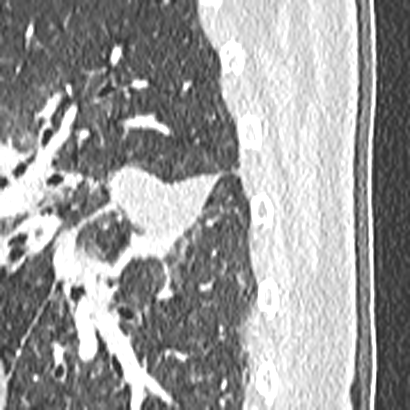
Chest CT, enlarged sagittal reformatted image, lung window.
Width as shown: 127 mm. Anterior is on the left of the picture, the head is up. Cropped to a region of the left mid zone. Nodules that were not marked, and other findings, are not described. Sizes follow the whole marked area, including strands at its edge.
FINDINGS: A lobulated or irregular solid mass is seen in the mid zone of the left lung; it measures about 36 by 28 mm on this plane. It is of uniform soft-tissue density and hides the vessels within it.
Conclusion: Left mid zone: solid mass, 36 mm.